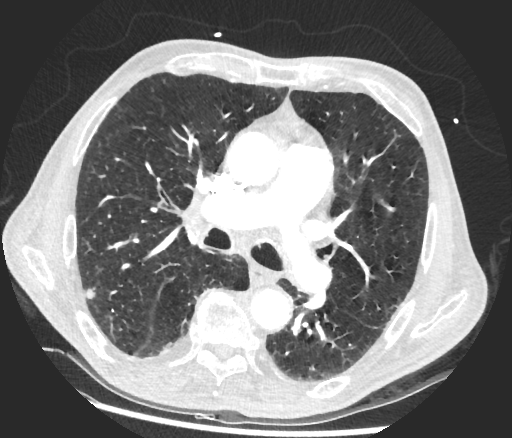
Thoracic CT with intravenous contrast, transverse slice, lung window settings.
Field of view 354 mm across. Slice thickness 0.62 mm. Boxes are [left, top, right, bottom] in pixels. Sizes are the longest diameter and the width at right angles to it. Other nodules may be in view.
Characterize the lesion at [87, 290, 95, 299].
Solid pulmonary nodule in the right lung, posteriorly, about 7 mm. It is of uniform soft-tissue density and hides the vessels within it.